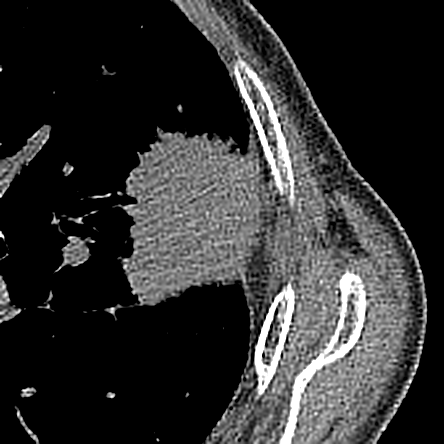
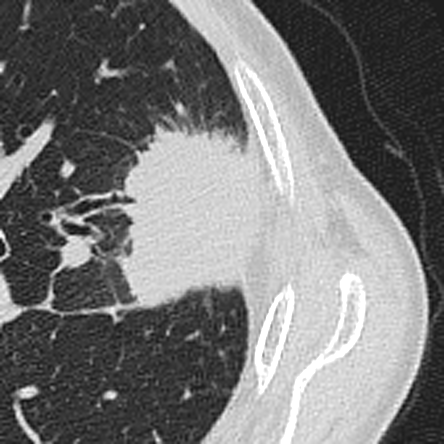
CT of the lungs, magnified transverse slice, shown in a soft-tissue window and a lung window.
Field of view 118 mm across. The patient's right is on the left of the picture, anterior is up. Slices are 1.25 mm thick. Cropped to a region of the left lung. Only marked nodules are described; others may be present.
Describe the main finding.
Solid lung mass in the left lung, in contact with the chest wall pleura, about 53 x 42 mm.
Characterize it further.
It is of soft-tissue attenuation, about 30 HU.